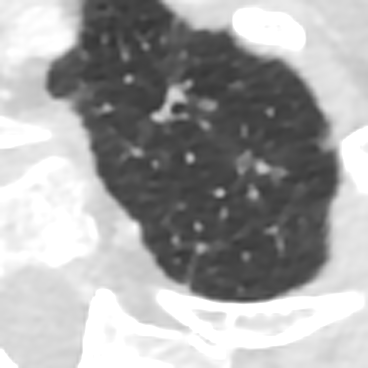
CT of the lungs, enlarged transverse slice, lung window.
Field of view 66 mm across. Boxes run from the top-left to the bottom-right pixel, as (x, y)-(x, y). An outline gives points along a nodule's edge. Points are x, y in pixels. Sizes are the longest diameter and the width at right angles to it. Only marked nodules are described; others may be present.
Description: At least four nodules are seen on this slice. (1) 10 x 4 mm irregular nodule or cluster of touching nodules, peripheral, within (151, 84)-(192, 123). (2) Nodule, 3 mm, within (201, 100)-(216, 109). (3) Cluster of touching nodules or irregular nodule, 9 x 4 mm, outline (241, 162) (242, 175) (252, 167) (259, 176) (274, 180) (287, 174) (286, 168) (272, 167) (255, 154) (246, 154). (4) 4 mm nodule, abutting the pleura, within (321, 134)-(337, 156).
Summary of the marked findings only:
Multiple pulmonary nodules, up to 10 mm here.